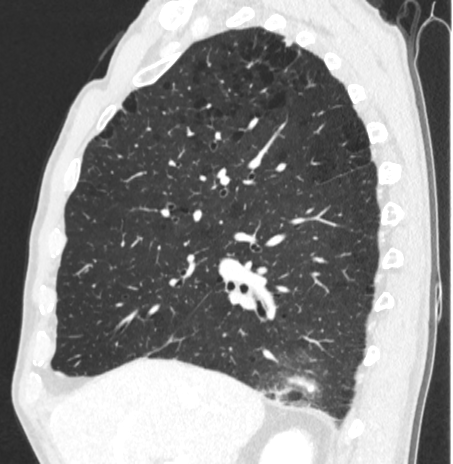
Thoracic CT, sagittal reformatted image, lung window settings.
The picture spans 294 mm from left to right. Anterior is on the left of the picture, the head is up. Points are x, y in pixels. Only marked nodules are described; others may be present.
Solid nodule in the upper lobe, posteriorly, about 6 by 4 mm. It is dense throughout, with no ground-glass part. Location on the image: (289, 42).